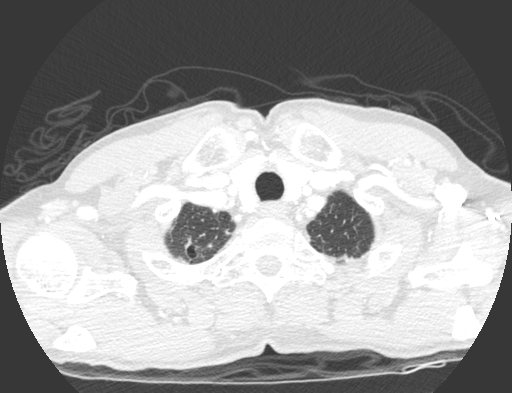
Chest CT, four axial slices from top to bottom, lung window (level -600, width 1500 HU).
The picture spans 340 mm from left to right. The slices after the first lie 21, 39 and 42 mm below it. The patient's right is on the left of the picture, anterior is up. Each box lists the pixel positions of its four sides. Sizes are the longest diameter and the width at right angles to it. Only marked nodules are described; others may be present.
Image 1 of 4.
No nodule is recorded at this level.
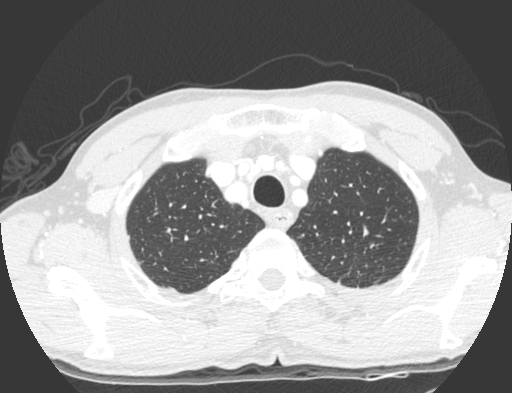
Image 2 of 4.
No marked nodule on this slice.
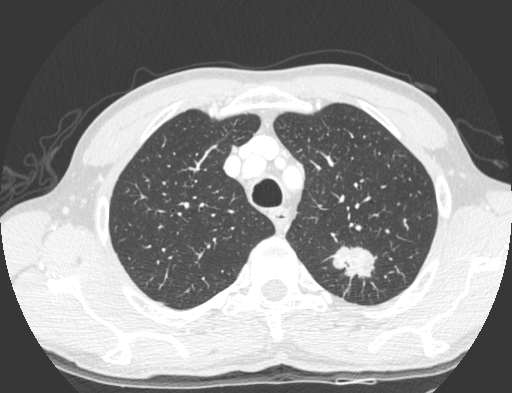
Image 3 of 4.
This slice shows a solid nodule of about 26 x 20 mm in the left upper zone, posterior, surrounded by aerated lung. Location on the image: left=335, top=248, right=372, bottom=276.
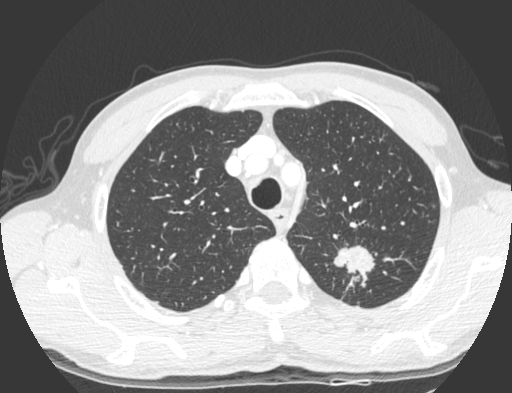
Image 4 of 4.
This slice shows a solid nodule of about 26 x 18 mm in the left upper lung, posteriorly, surrounded by aerated lung. It is dense throughout, with no ground-glass part. Position: left=335, top=246, right=373, bottom=271.
Impression: Solid nodule in the left upper zone, up to 26 mm on these images.